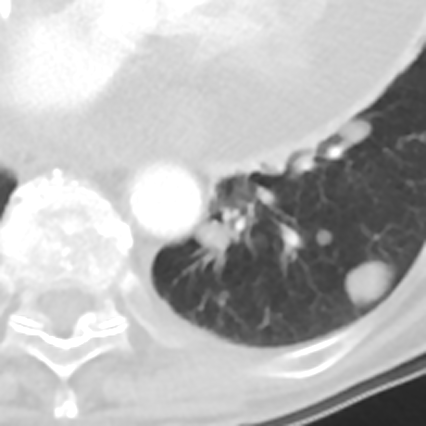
Chest CT, seven enlarged axial slices from top to bottom, lung window.
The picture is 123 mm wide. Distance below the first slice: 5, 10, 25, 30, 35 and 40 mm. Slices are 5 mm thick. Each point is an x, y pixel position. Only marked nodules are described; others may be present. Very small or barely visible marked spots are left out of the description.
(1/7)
There are four pulmonary nodules on this slice. (1) 1.2 x 0.8 cm solid nodule, at (215, 237). (2) Nodule, 0.5 x 0.5 cm, away from the chest wall, at (324, 238). (3) 1.0 x 0.6 cm nodule, at (354, 134). (4) 1.6 x 1.2 cm nodule, abutting the pleura, at (367, 282).
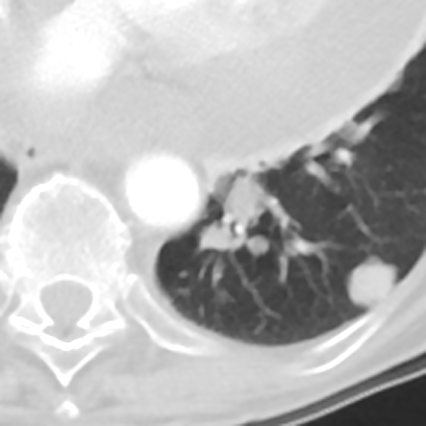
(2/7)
Two nodules are seen on this slice. (1) 2.5 x 2.0 cm solid nodule, at (245, 206). (2) Nodule, 1.7 x 1.3 cm, abutting the pleura, at (373, 280).
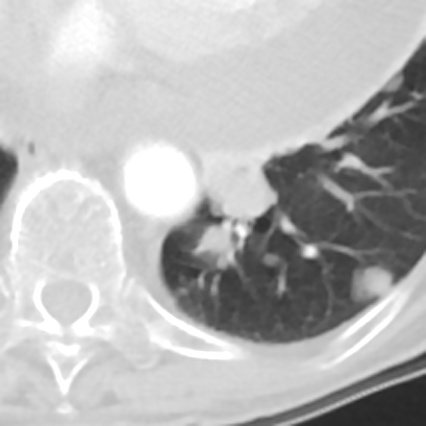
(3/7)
Three nodules are seen on this slice. (1) Solid nodule, 1.4 x 1.1 cm, at (216, 243). (2) 1.9 x 1.7 cm solid nodule, at (245, 196). (3) Nodule, 1.4 x 1.0 cm, at (369, 282).
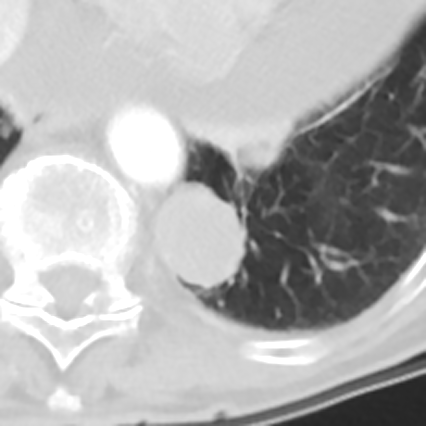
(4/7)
This slice shows a solid mass of about 3.3 x 2.8 cm in the lung.
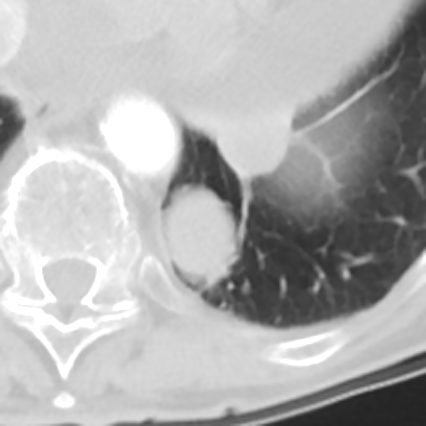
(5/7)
Two lesions are seen on this slice. (1) 3.1 x 2.0 cm solid mass, at (201, 236). (2) Nodule, 2.4 x 1.9 cm, at (252, 150).
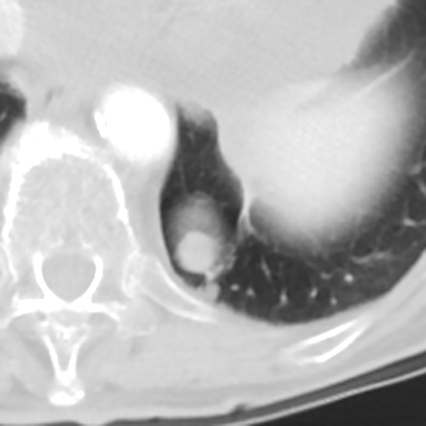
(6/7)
This slice shows a solid nodule of about 2.3 x 1.8 cm in the lung.
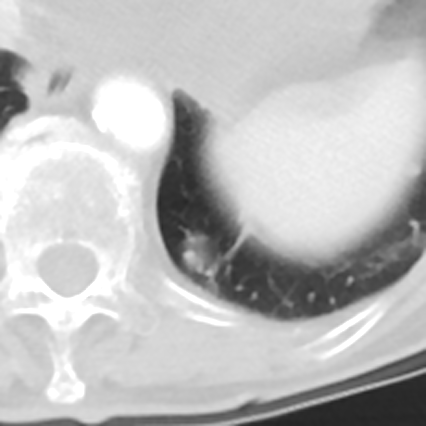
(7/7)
A solid nodule is seen in the lung; it measures about 1.3 x 1.0 cm on this slice.
Summary: Multiple pulmonary lesions.